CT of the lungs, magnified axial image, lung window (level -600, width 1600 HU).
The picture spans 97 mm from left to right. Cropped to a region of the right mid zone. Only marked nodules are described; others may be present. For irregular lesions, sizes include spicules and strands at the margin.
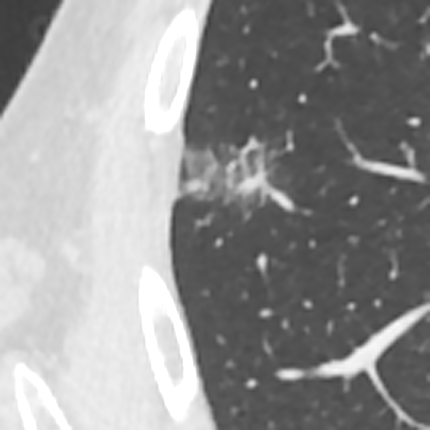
This slice shows an irregular nodule or cluster of touching nodules of about 1.8 x 1.1 cm in the right mid lung, peripheral. It has both a ground-glass part and a denser solid part.